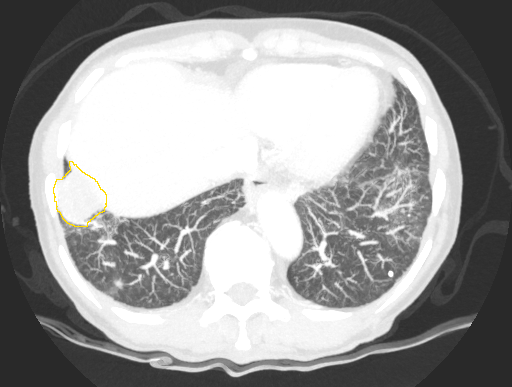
Chest CT with intravenous contrast, axial MIP over 10 mm, lung window settings.
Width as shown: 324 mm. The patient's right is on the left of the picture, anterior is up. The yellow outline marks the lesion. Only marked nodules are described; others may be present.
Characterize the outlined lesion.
A solid lesion is seen in the right basal zone; it measures about 42 by 32 mm on this projection.